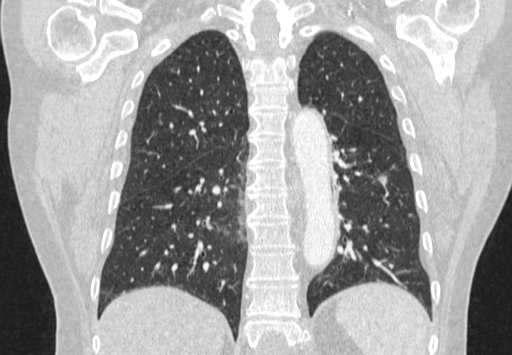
Chest CT, contrast-enhanced, coronal reconstruction, lung window (level -450, width 1500 HU).
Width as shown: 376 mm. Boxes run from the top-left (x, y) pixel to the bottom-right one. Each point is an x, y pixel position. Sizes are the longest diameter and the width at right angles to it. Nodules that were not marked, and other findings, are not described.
Description: Two nodules are seen on this plane. (1) 7 mm solid pulmonary nodule in the mid zone of the left lung, within (379, 177) to (387, 184). (2) 4 mm pulmonary nodule in the left lower lung, at (410, 215).
IMPRESSION: Multiple pulmonary nodules in the left lung, up to 7 mm here.